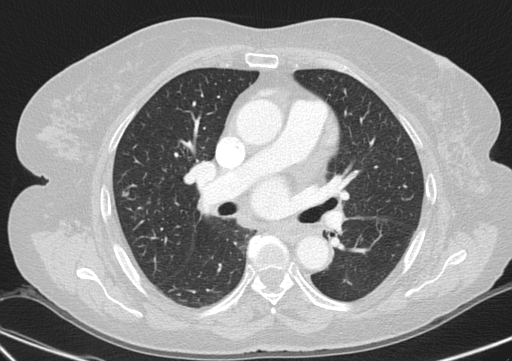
Chest CT, contrast-enhanced, axial image, lung window settings.
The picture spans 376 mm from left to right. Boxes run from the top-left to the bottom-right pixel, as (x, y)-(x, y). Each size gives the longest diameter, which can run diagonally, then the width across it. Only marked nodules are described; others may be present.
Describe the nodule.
This slice shows a nodule of about 6 mm in the mid zone of the right lung, close to the pleura.
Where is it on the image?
It lies within (122, 191)-(129, 197).